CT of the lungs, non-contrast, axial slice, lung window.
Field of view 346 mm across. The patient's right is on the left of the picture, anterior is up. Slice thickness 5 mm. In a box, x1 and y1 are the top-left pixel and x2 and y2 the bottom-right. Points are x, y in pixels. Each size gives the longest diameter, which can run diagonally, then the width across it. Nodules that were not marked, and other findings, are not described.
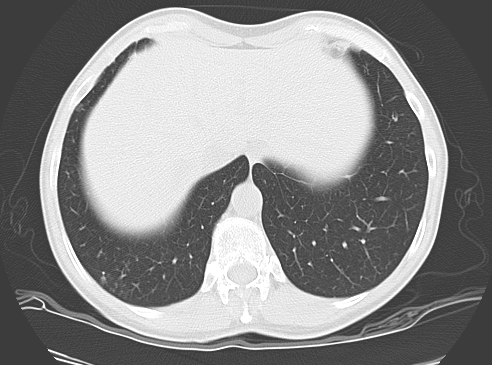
On this image: Two nodules are seen on this slice. (1) 0.7 x 0.4 cm nodule in the right basal lung, anterior, against the costal pleura, within x1=75 y1=104 x2=83 y2=112. (2) 0.7 x 0.5 cm nodule in the right basal lung, posteriorly, at (103, 279).
Summary: Two pulmonary nodules in the right lung, the largest 0.7 cm on this slice.